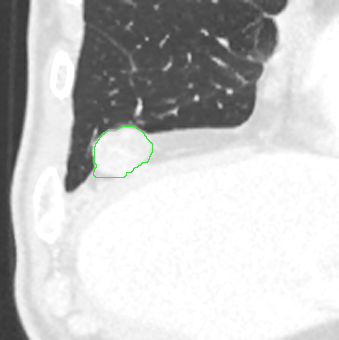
Thoracic CT, coronal reformat, magnified, lung window (level -600, width 1500 HU).
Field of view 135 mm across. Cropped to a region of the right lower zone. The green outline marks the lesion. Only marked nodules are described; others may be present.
There is a solid pulmonary nodule in the right lower zone, measuring about 25 by 18 mm.